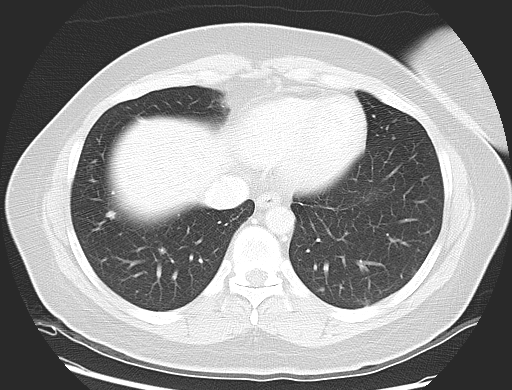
CT of the chest with intravenous contrast, whole-chest slice followed by magnified views.
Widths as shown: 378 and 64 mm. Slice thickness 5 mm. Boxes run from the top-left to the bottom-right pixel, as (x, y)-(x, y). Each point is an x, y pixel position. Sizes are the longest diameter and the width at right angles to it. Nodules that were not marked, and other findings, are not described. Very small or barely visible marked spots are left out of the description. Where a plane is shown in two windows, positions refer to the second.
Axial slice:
There are four pulmonary nodules on this slice. (1) Nodule, 0.9 x 0.7 cm, in the right lower lobe, within (106, 211)-(117, 220). (2) 0.8 x 0.7 cm nodule in the right lower lobe, posteriorly, surrounded by aerated lung, within (157, 247)-(167, 255). (3) 0.5 x 0.4 cm nodule in the left lower lung, posteriorly, subpleural, within (319, 287)-(325, 291). (4) 0.4 x 0.3 cm nodule in the lower zone of the left lung, anterior, away from the chest wall, at (394, 138).
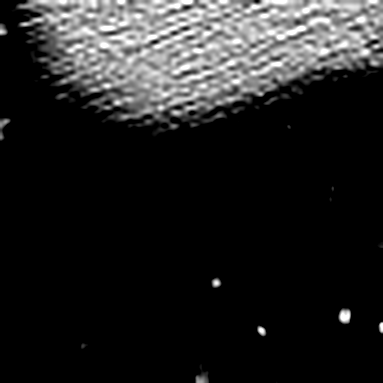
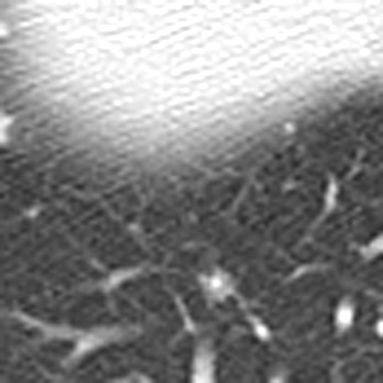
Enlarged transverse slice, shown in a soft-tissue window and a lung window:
A nodule is seen in the lung, surrounded by aerated lung; it measures about 0.8 x 0.7 cm on this slice. Location on the image: (194, 269)-(241, 307).
Conclusion: These slices show multiple nodules in both lungs.